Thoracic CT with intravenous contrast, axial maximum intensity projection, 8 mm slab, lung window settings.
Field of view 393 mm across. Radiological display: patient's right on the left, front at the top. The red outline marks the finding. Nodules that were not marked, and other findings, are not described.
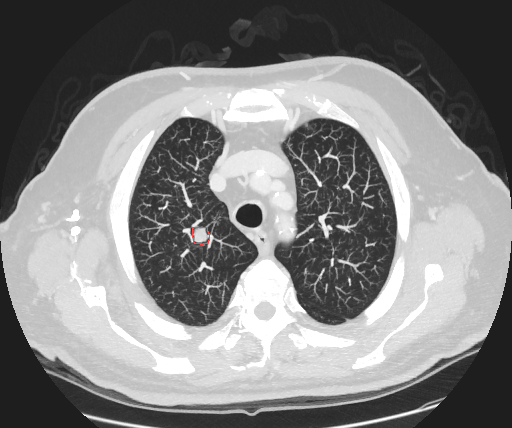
This projection shows a solid pulmonary nodule of about 1.4 x 1.4 cm in the right upper lobe.